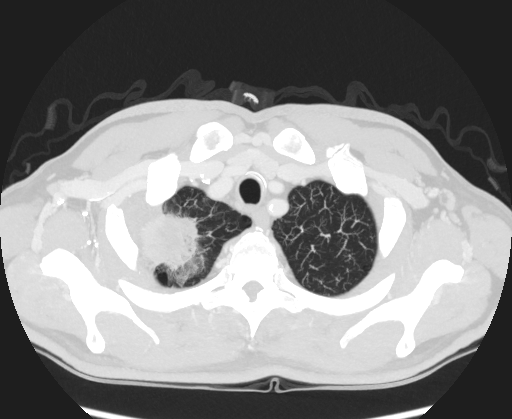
Chest CT, 11 mm axial MIP, lung window settings.
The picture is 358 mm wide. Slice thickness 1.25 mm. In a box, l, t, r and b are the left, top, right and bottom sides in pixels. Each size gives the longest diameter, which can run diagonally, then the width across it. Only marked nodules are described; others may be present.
This projection shows a mass of about 42 by 42 mm in the right upper lobe. It lies within l=140, t=214, r=197, b=268.